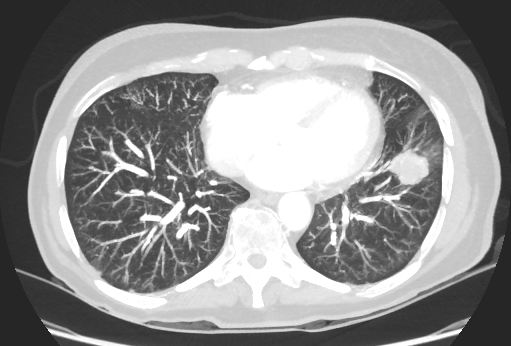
Thoracic CT, axial maximum intensity projection, 11 mm slab, lung window.
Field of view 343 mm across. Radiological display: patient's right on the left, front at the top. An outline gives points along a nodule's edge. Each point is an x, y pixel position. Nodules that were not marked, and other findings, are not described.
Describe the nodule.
This projection shows a solid nodule of about 30 x 24 mm in the left lower lung.
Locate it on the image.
Its outline runs through 407,150 395,157 385,170 395,172 402,183 412,184 429,176 429,171 424,157 419,157 410,150.